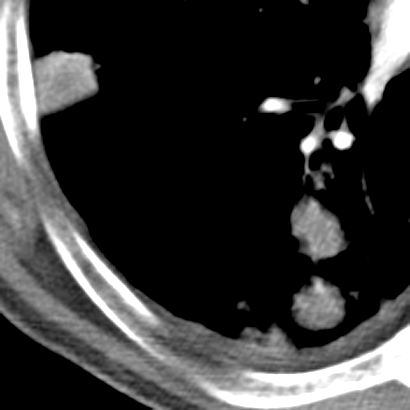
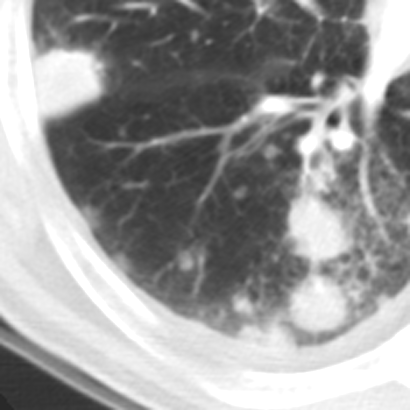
Thoracic CT, enlarged transverse slice, shown in a soft-tissue window and a lung window.
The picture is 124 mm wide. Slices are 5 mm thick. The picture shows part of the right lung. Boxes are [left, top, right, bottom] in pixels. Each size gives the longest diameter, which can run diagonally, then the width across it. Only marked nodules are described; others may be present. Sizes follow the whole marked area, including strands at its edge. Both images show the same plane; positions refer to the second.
Description: This slice shows at least six lesions. (1) 24 x 24 mm pulmonary nodule in the right lung, abutting the pleura, within [30, 51, 108, 120]. (2) Pulmonary nodule, 8 mm, in the right lung, abutting the pleura, within [82, 210, 104, 233]. (3) 7 mm pulmonary nodule in the right lung, abutting the pleura, within [114, 252, 132, 274]. (4) 5 mm pulmonary nodule in the right lung, within [179, 256, 195, 272]. (5) Irregular mass or group of merging nodules, 35 x 24 mm, in the right lung, within [231, 270, 346, 344]. (6) Solid pulmonary nodule, 23 x 20 mm, in the right lung, within [282, 193, 351, 267].
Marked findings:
Multiple pulmonary lesions, up to 35 mm here.